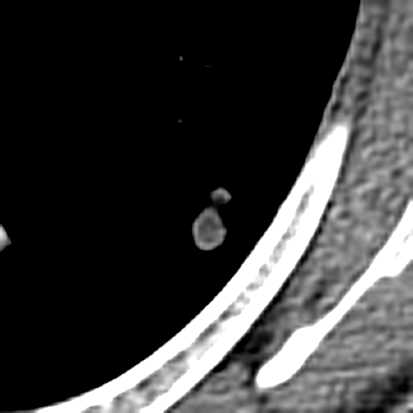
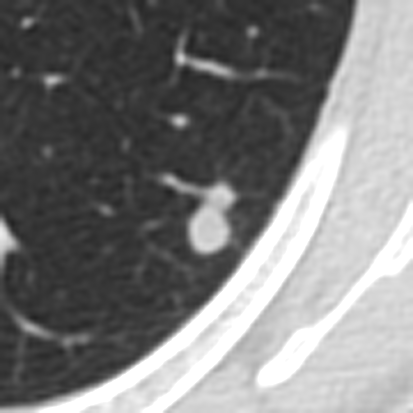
Chest CT, axial image, magnified, shown in a soft-tissue window and a lung window.
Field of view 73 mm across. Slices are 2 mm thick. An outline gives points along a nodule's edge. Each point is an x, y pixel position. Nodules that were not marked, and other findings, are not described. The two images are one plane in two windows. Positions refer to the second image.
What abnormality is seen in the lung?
There is a solid nodule in the lung, subpleural, measuring about 14 by 8 mm.
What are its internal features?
It lies about 3 mm from the chest wall pleura.
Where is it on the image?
Its edge follows (227, 184) (209, 187) (193, 218) (193, 249) (204, 260) (223, 251) (233, 235) (226, 211) (237, 194).